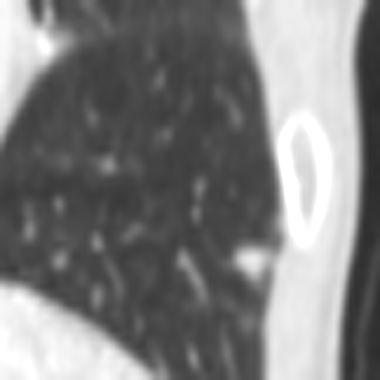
Thoracic CT, enlarged coronal reformatted image, lung window (level -550, width 1400 HU).
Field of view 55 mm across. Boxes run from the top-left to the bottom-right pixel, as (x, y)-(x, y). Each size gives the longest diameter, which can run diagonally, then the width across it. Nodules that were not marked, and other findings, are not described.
On this image: Nodule in the lung, about 0.6 x 0.6 cm. Its bounding box is (236, 242)-(276, 275).
Impression: Nodule in the lung, 0.6 cm in average diameter.